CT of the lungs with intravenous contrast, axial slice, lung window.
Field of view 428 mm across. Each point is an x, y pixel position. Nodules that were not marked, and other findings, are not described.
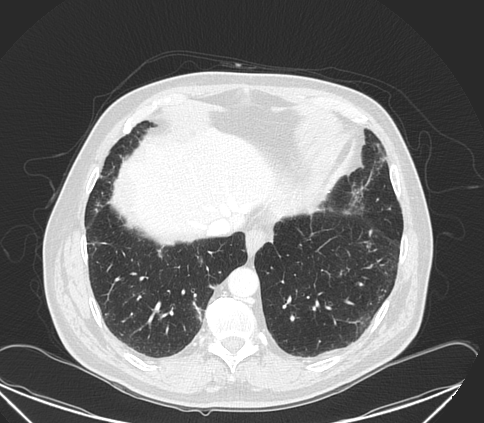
This slice shows a lung nodule of about 4 mm in the basal zone of the left lung, surrounded by aerated lung. Position: (371, 232).